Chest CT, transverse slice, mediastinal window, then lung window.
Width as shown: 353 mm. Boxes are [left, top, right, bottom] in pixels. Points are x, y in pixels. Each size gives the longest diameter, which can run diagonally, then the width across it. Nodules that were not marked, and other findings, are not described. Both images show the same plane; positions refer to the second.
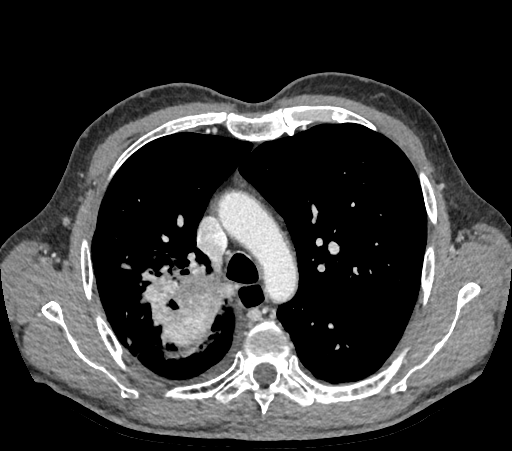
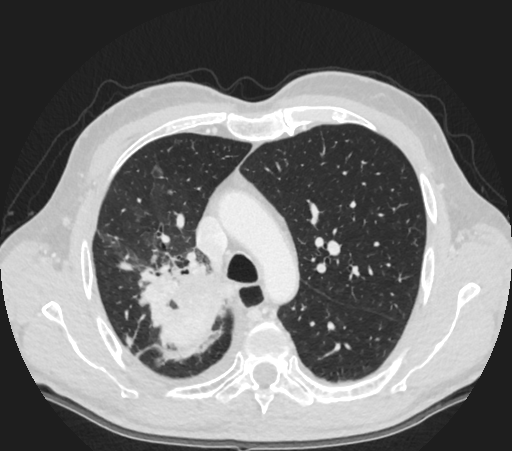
Two lesions are seen on this slice. (1) Nodule, 9 by 4 mm, in the right upper lung, posteriorly, abutting the pleura, at (129, 341). (2) 70 by 61 mm solid mass in the right upper lobe, abutting the mediastinal or hilar structures, within [140, 268, 227, 361].